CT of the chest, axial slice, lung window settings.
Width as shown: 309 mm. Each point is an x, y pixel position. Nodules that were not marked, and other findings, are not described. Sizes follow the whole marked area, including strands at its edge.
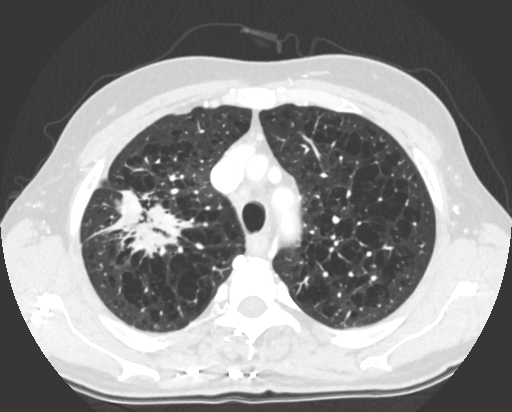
This slice shows a solid mass of about 53 by 41 mm in the right upper lung. It lies at (162, 231).